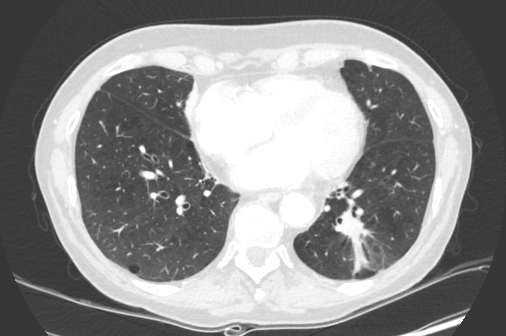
CT of the chest, whole-chest slice followed by magnified views.
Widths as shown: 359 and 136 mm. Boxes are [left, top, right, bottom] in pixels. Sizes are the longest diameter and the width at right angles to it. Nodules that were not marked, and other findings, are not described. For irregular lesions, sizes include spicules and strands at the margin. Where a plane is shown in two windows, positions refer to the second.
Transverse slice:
A solid nodule is seen in the left lower lobe, posteriorly, away from the chest wall; it measures about 26 x 20 mm on this slice. Location on the image: [337, 210, 368, 244].
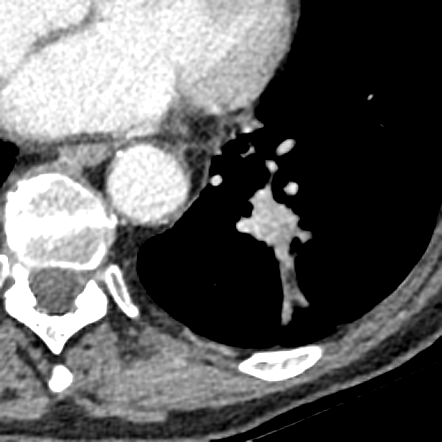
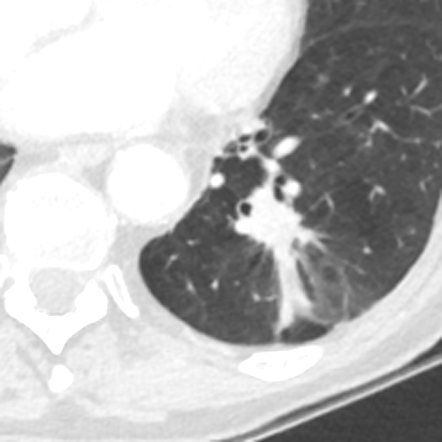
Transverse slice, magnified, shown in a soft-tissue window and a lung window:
The nodule measures about 26 x 20 mm here. It is of soft-tissue attenuation, about 110 HU. Position: [239, 184, 312, 264].
Summary: Solid nodule in the left lower lobe, up to 26 mm on these images.